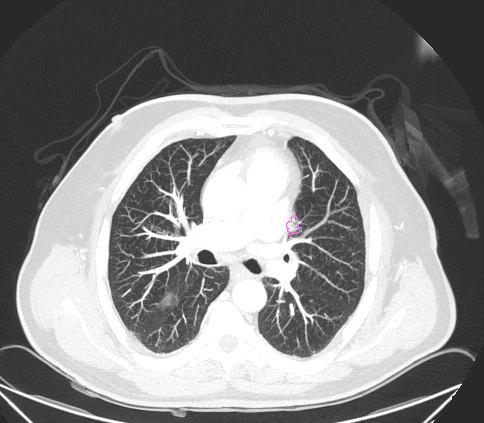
Thoracic CT, axial maximum intensity projection, 11 mm slab, lung window (level -550, width 1400 HU).
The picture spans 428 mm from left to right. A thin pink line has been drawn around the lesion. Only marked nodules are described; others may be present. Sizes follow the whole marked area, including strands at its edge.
FINDINGS: Irregular nodule or cluster of touching nodules in the left lung, about 16 x 13 mm.